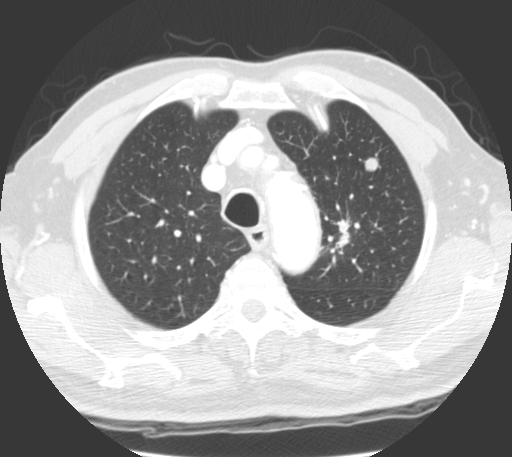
CT of the lungs, contrast-enhanced, four axial slices from top to bottom, lung window (level -600, width 1500 HU).
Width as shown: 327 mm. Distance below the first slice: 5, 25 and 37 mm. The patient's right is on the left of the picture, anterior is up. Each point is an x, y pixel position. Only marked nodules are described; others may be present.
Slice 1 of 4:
Two nodules are seen on this slice. (1) Solid mass, 18 x 8 mm, in the apical zone of the left lung, at (345, 236). (2) 11 x 9 mm solid nodule in the left upper lung, anteriorly, at (372, 164).
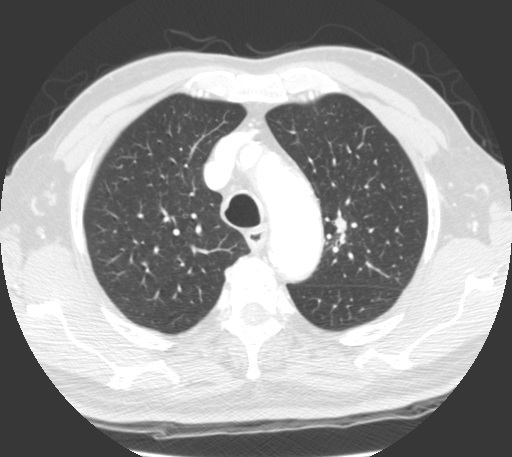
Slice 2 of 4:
Solid mass in the left apical zone, about 18 x 8 mm. It is larger on the slices above. It lies at (341, 224).
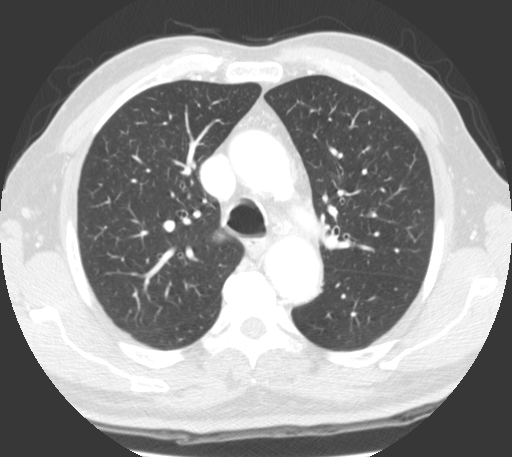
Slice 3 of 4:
No marked nodule on this slice.
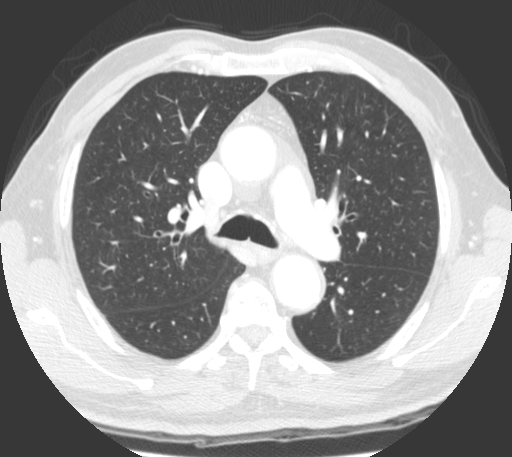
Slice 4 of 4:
No marked nodule on this slice.
Summary: Two nodules are seen on these slices in the left lung.